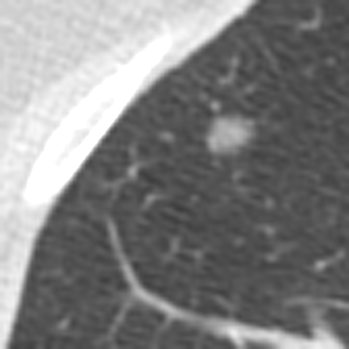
Thoracic CT, targeted axial image, lung window (level -600, width 1500 HU).
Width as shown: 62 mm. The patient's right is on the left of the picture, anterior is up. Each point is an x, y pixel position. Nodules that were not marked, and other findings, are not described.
A solid nodule is seen in the lung; it measures about 0.9 x 0.7 cm on this slice. Position: (226, 135).